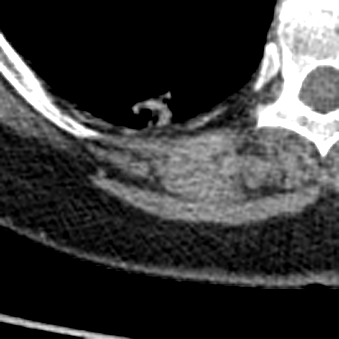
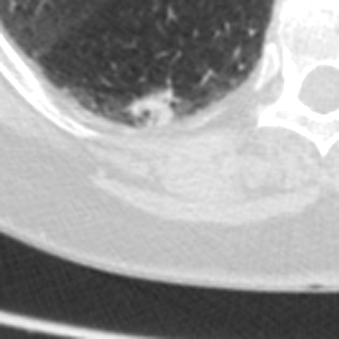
CT of the lungs, targeted axial slice, mediastinal window, then lung window.
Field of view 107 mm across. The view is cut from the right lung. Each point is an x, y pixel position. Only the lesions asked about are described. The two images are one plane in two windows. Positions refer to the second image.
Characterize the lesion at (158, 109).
Pulmonary nodule in the right lung, about 2.1 x 1.3 cm.